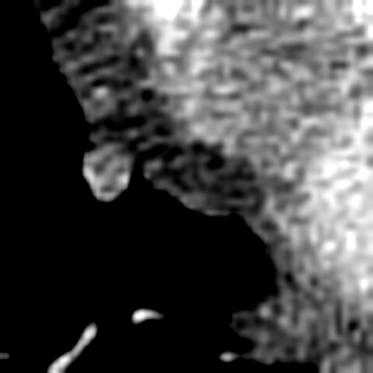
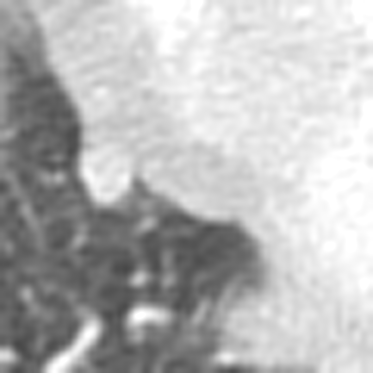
Thoracic CT, enlarged axial slice, mediastinal window, then lung window.
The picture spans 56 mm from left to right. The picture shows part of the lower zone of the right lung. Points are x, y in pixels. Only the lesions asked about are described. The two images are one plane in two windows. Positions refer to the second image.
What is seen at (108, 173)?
Oval solid nodule in the lower zone of the right lung, about 12 by 8 mm. It is of uniform soft-tissue density and hides the vessels within it.